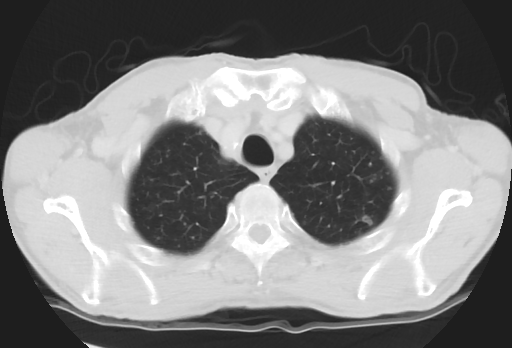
Thoracic CT, axial image through the upper lungs, lung window (level -450, width 1500 HU).
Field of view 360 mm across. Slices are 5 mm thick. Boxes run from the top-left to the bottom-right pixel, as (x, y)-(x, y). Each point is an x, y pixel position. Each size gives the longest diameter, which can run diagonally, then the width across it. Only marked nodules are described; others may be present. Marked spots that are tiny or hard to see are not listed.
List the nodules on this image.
This slice shows at least six nodules. (1) Pulmonary nodule, 8 by 6 mm, in the upper zone of the left lung, posterior, close to the pleura, within (362, 216)-(372, 225). (2) Pulmonary nodule, 3 mm, in the left upper zone, away from the chest wall, at (371, 181). (3) 3 mm pulmonary nodule in the left upper zone, at (375, 175). (4) 3 mm pulmonary nodule in the left upper zone, peripheral, at (380, 178). (5) 2 mm pulmonary nodule in the left upper zone, at (387, 173). (6) Pulmonary nodule, 3 mm, in the upper zone of the left lung, subpleural, at (390, 188).